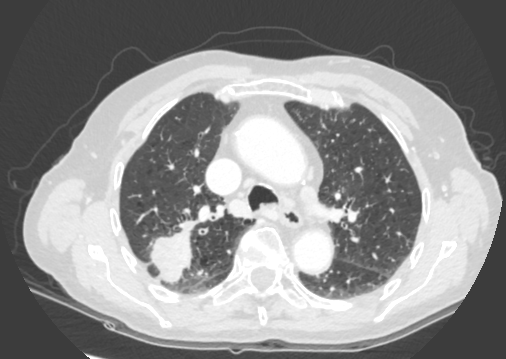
Chest CT, an overview slice, then enlarged views.
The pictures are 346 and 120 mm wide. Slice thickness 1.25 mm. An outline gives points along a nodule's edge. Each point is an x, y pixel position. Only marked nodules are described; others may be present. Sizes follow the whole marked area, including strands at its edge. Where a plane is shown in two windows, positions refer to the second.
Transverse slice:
This slice shows an irregular solid mass of about 4.7 x 2.9 cm in the upper zone of the right lung, posteriorly. Its edge follows 198,221 187,222 178,234 171,238 160,238 156,241 152,259 160,269 160,277 162,279 176,281 182,274 182,269 189,267 191,258 189,231.
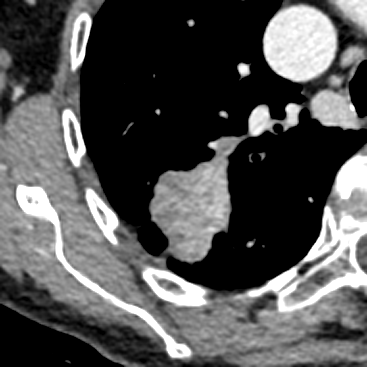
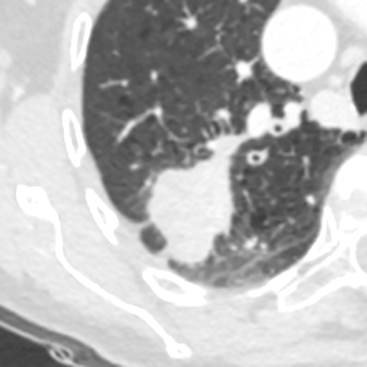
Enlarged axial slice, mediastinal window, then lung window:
The mass measures about 4.7 x 2.9 cm here. On the soft-tissue window it remains visible, about 90 HU. Its outline runs through 246,136 223,138 206,162 159,177 150,215 166,235 171,257 200,262 214,246 214,236 228,232 233,212 228,158.
Impression: Solid mass in the right upper zone, up to 4.7 cm on these images.